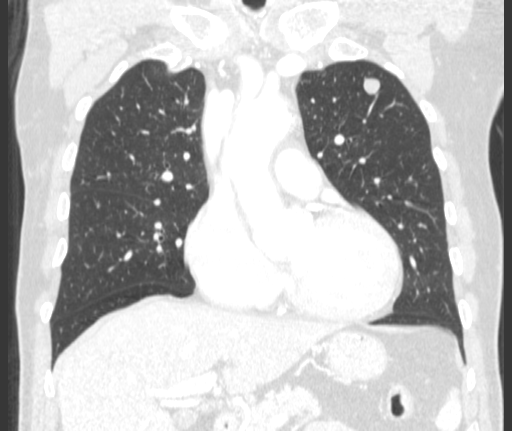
CT of the chest, contrast-enhanced, coronal reconstruction, lung window.
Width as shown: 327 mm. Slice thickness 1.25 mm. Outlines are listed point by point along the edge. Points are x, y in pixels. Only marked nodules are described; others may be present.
On this image: This plane shows a solid nodule of about 1.3 x 1.2 cm in the left upper lobe. It is of uniform soft-tissue density and hides the vessels within it. Outline: 365,78 363,83 365,91 369,95 374,95 377,93 380,87 379,80 377,78.
Summary: Solid nodule in the left upper lobe, 1.3 cm.